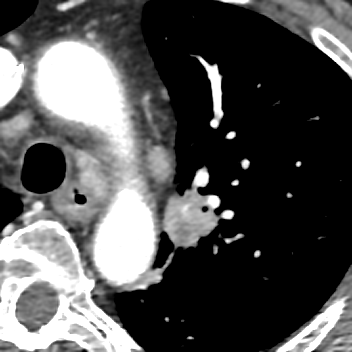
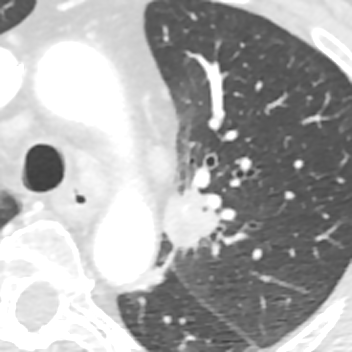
CT of the chest, axial slice, magnified, mediastinal window, then lung window.
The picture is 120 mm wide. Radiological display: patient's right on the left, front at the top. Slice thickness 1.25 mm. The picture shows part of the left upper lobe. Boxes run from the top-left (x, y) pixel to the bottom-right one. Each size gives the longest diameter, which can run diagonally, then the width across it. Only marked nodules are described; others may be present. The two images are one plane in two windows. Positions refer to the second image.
On this image: A solid lung nodule is seen in the left upper lobe, abutting the mediastinal or hilar structures; it measures about 20 by 19 mm on this slice. It is dense throughout, with no ground-glass part. It is of soft-tissue attenuation, about 100 HU. Location on the image: (165, 193) to (217, 250).
Conclusion: Solid lung nodule in the left upper lobe, 20 mm.